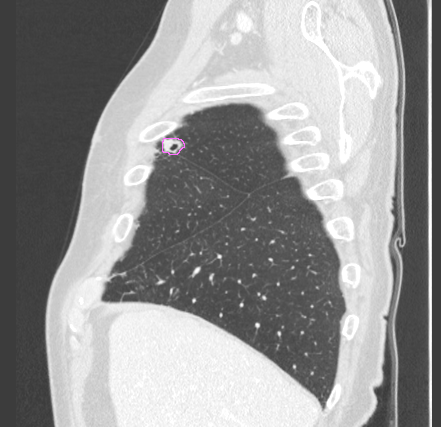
Thoracic CT with intravenous contrast, sagittal reformat, lung window (level -600, width 1600 HU).
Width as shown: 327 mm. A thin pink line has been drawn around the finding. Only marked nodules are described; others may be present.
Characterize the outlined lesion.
This plane shows a lesion of about 16 x 13 mm in the lung, anterior.